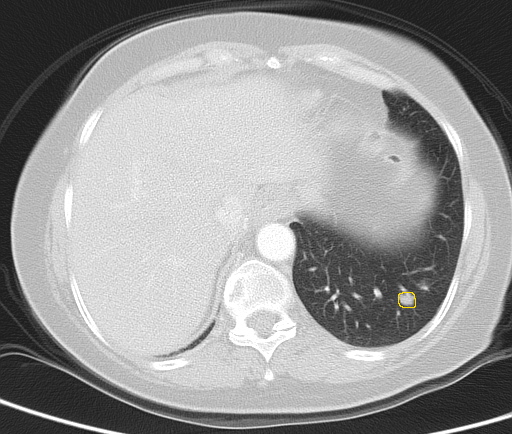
CT of the lungs, contrast-enhanced, axial image, lung window.
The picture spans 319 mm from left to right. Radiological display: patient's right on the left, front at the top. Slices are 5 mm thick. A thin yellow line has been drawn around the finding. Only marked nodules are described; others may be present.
Description: There is a nodule in the left lower zone, posteriorly, measuring about 12 by 10 mm.
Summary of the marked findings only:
12 mm nodule in the left lower lung.